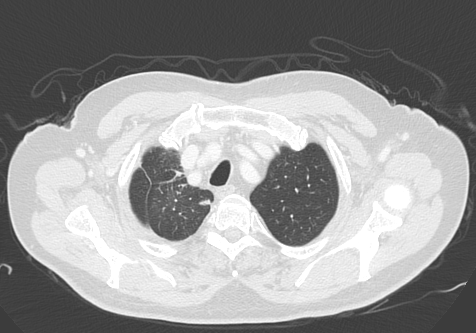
Chest CT with intravenous contrast, axial slice, lung window.
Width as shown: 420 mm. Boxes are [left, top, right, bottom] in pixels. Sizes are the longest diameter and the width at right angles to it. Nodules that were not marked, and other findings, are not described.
This slice shows an irregular nodule or cluster of touching nodules of about 8 x 3 mm in the right upper lobe. It lies within [201, 201, 210, 204].